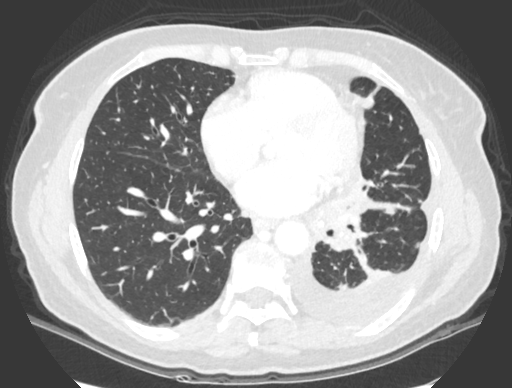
Thoracic CT, five axial slices from top to bottom, lung window.
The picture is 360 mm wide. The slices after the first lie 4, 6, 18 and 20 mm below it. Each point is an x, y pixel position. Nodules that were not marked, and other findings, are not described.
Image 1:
There are two pulmonary nodules on this slice. (1) Solid nodule, 0.7 x 0.6 cm, in the left lung, at (392, 212). (2) 0.5 x 0.3 cm nodule in the left lung, posteriorly, at (418, 244).
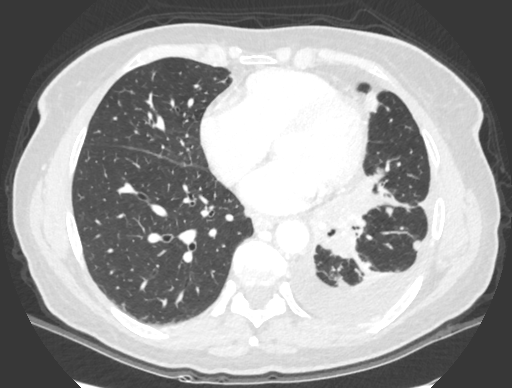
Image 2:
Two nodules are seen on this slice. (1) 0.6 x 0.5 cm solid nodule in the left lung, at (389, 210). (2) Nodule, 0.7 x 0.6 cm, in the left lung, posteriorly, abutting the pleura, at (418, 245).
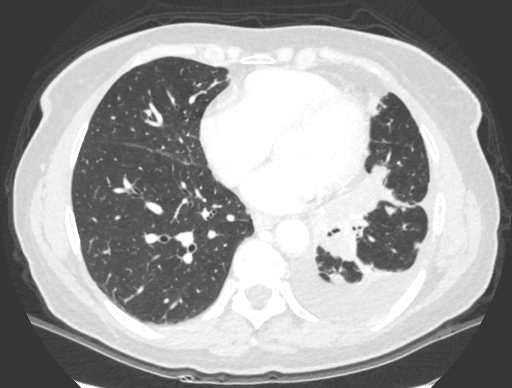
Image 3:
Two nodules are seen on this slice. (1) 0.8 x 0.6 cm solid nodule in the left lung, at (390, 211). (2) 0.6 x 0.4 cm nodule in the left lung, posterior, at (416, 245).
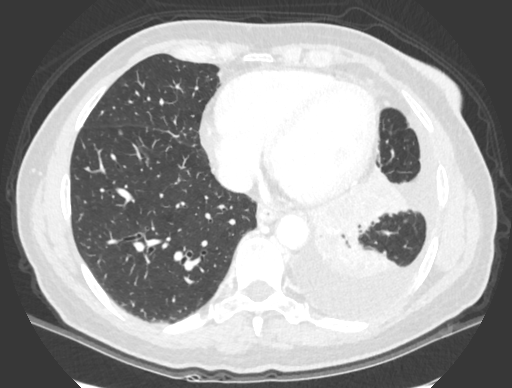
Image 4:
This slice shows a nodule of about 0.4 x 0.3 cm in the left lung, posterior. Position: (405, 220).
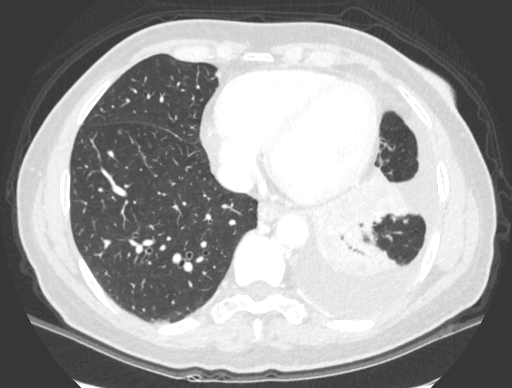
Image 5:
There is a nodule in the left lung, posteriorly, peripheral, measuring about 0.6 x 0.4 cm. Distance to the pleura is about 8 mm. Position: (405, 222).
Summary: Multiple pulmonary nodules in the left lung.